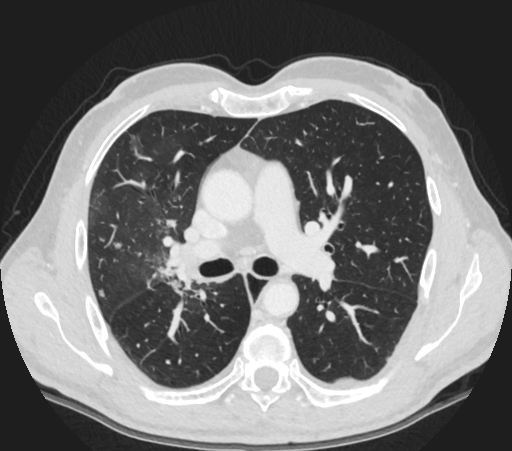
Chest CT, contrast-enhanced, six axial slices from top to bottom, lung window (level -450, width 1500 HU).
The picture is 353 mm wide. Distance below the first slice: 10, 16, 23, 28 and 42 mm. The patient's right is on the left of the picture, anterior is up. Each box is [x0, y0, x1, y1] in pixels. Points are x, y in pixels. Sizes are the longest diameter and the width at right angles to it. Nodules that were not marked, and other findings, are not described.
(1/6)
Nodule in the right mid lung, peripheral, about 0.6 x 0.4 cm. Position: (101, 292).
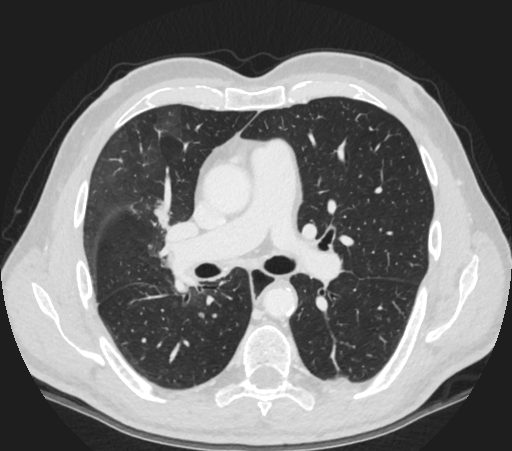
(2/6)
This slice shows two pulmonary nodules. (1) Nodule, 0.5 x 0.4 cm, in the right mid zone, posteriorly, surrounded by aerated lung, within [199, 313, 205, 317]. (2) 0.3 x 0.2 cm nodule in the right mid zone, posteriorly, at (214, 315).
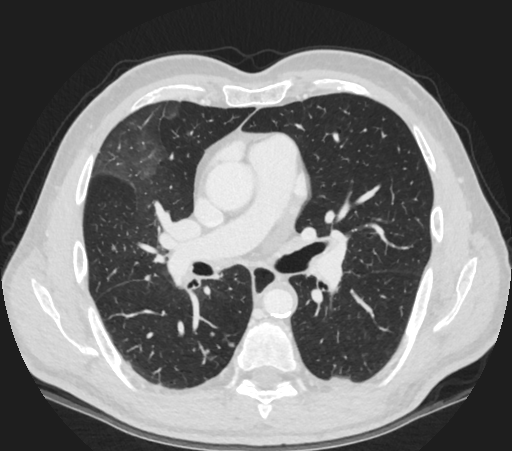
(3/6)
This slice shows two pulmonary nodules. (1) Nodule, 0.3 x 0.3 cm, in the right mid zone, posterior, at (212, 333). (2) 0.3 x 0.3 cm nodule in the mid zone of the right lung, posterior, at (230, 345).
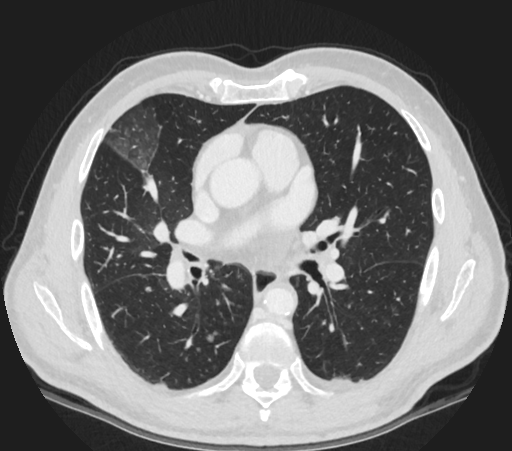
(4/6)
Three nodules are seen on this slice. (1) 0.4 x 0.4 cm nodule in the right mid zone, surrounded by aerated lung, at (148, 289). (2) Nodule, 0.5 x 0.4 cm, in the right mid lung, posteriorly, at (210, 338). (3) Nodule, 0.3 x 0.2 cm, in the right mid zone, at (239, 277).
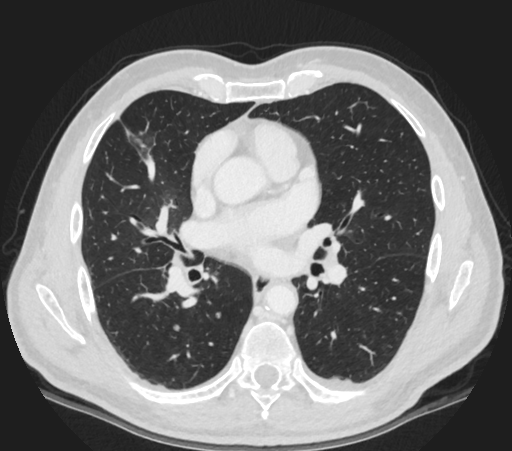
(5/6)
This slice shows two pulmonary nodules. (1) 0.5 x 0.5 cm nodule in the right mid lung, posterior, surrounded by aerated lung, within [173, 324, 180, 331]. (2) 0.5 x 0.5 cm nodule in the right mid lung, posteriorly, surrounded by aerated lung, within [215, 312, 221, 319].
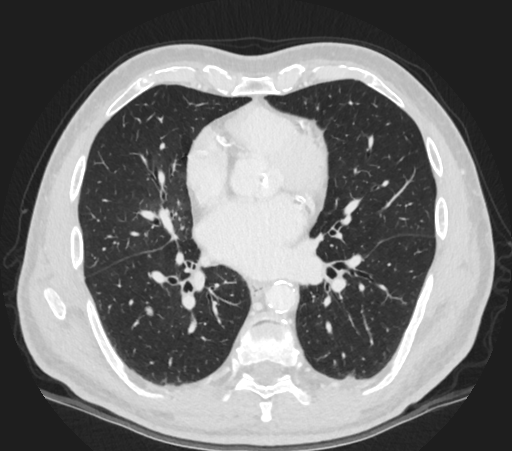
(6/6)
This slice shows a solid nodule of about 0.6 x 0.5 cm in the right lung, posterior, surrounded by aerated lung. It is dense throughout, with no ground-glass part. Its bounding box is [146, 308, 152, 315].
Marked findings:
These slices show multiple nodules in the right lung.